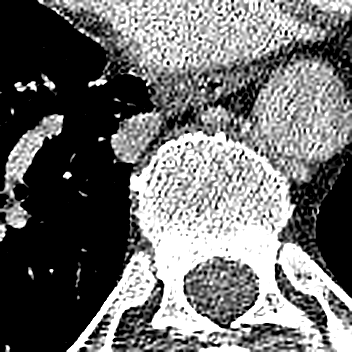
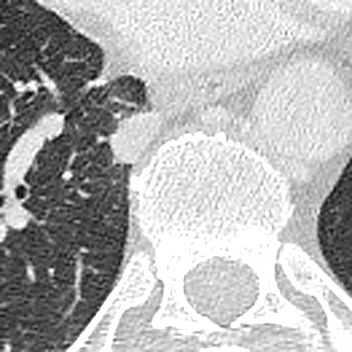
CT of the lungs, several views of one lung nodule.
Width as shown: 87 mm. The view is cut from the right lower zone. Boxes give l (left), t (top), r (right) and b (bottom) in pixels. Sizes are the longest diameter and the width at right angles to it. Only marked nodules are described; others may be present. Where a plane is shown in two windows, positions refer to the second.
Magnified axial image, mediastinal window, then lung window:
Solid lung nodule in the right lower zone, about 16 x 10 mm. It is dense throughout, with no ground-glass part. Location on the image: l=110, t=110, r=163, b=163.
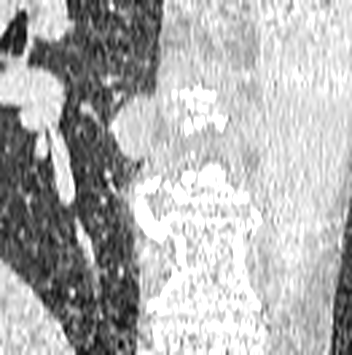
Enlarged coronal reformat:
There is an oval solid lung nodule in the right lower zone, measuring about 16 x 10 mm. Location on the image: l=115, t=96, r=157, b=161.
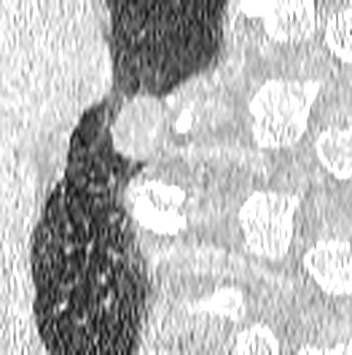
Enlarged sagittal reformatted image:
This plane shows a solid lung nodule of about 18 x 13 mm in the right lower zone. Position: l=113, t=96, r=160, b=161.
IMPRESSION: Solid lung nodule in the right lower zone. It has a volume of about 1.2 mL and a craniocaudal extent of 16 mm.